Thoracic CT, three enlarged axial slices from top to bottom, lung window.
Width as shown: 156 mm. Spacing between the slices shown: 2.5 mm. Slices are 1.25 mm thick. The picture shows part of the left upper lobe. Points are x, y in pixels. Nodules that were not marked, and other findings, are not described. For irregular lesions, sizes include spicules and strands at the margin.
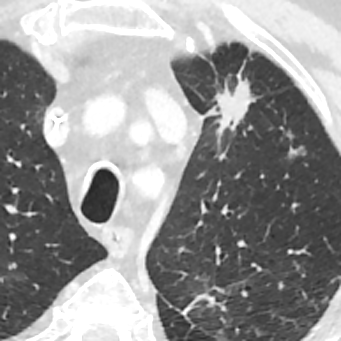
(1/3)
There are two pulmonary nodules on this slice. (1) 2.9 x 1.7 cm solid pulmonary nodule in the left upper lobe, at (234, 107). (2) 0.5 x 0.3 cm pulmonary nodule in the left lung, at (291, 135).
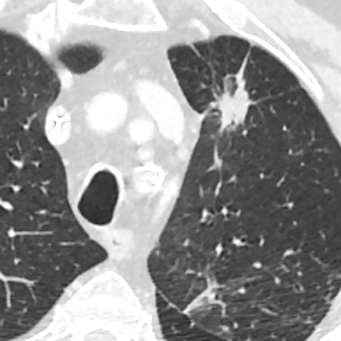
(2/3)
This slice shows a lobulated or irregular solid pulmonary nodule of about 3.0 x 1.6 cm in the left upper lobe.
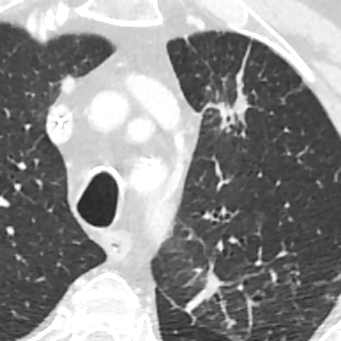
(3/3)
This slice shows a solid pulmonary nodule of about 1.7 x 1.0 cm in the left upper lobe.
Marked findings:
Two nodules are seen on these slices in the left lung.